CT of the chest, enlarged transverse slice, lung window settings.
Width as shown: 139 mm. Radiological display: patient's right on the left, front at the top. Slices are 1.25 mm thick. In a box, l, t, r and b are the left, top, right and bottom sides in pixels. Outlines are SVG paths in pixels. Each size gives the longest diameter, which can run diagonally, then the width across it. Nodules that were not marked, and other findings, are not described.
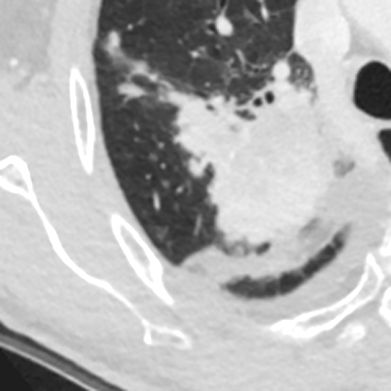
FINDINGS: This slice shows two pulmonary lesions. (1) 6 x 4 mm nodule, close to the pleura, within l=109, t=33, r=119, b=46. (2) Solid mass, 65 x 60 mm, abutting the mediastinal or hilar structures, outline M311 97L280 88L252 121L171 98L177 136L202 160L195 168L214 172L212 205L228 246L285 240L324 199L334 150Z.
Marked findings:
Two pulmonary lesions, the largest 65 mm on this slice.